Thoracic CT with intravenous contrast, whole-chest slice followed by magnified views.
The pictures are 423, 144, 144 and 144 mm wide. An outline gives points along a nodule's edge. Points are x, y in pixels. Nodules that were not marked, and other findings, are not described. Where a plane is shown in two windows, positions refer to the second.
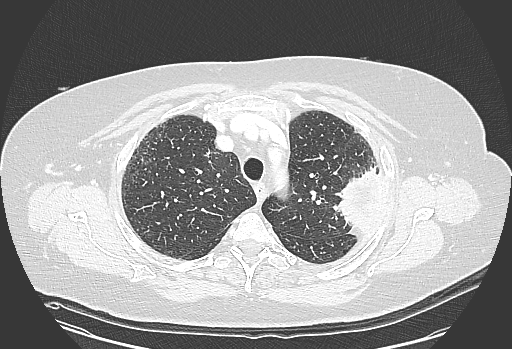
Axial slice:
There is a solid mass in the left upper zone, against the costal pleura, measuring about 6.4 x 3.9 cm. Its outline runs through 376,166 360,176 350,178 338,195 341,200 337,209 350,226 348,233 354,235 356,240 372,229 384,202 385,185 381,174 375,172.
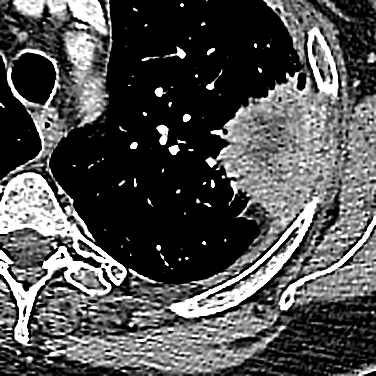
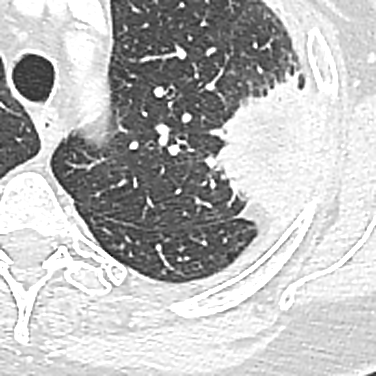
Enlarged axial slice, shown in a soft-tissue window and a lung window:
The mass measures about 6.4 x 3.9 cm here. On the soft-tissue window it remains visible, about 80 HU. Outline: 298,71 264,93 243,97 217,134 223,144 214,165 242,202 238,217 251,222 256,232 273,226 290,209 317,149 319,113 310,89 299,88.
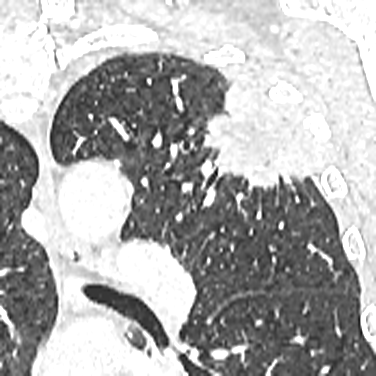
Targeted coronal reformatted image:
About 4.6 x 3.1 cm here. Its edge follows 231,85 224,113 210,119 203,140 217,147 219,172 237,172 252,185 311,175 311,154 299,153 283,125 273,124.
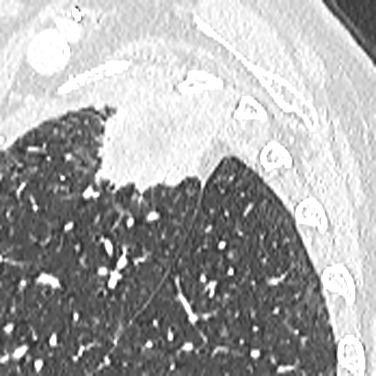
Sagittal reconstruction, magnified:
At this level it is about 5.2 x 3.2 cm. Its outline runs through 95,152 102,179 111,185 132,182 138,189 159,182 178,185 186,176 208,176 229,155 208,124 183,121 178,114 145,105 124,105 113,112.
Conclusion: Solid mass in the upper zone of the left lung. It has a volume of about 33 mL and a craniocaudal extent of 41 mm.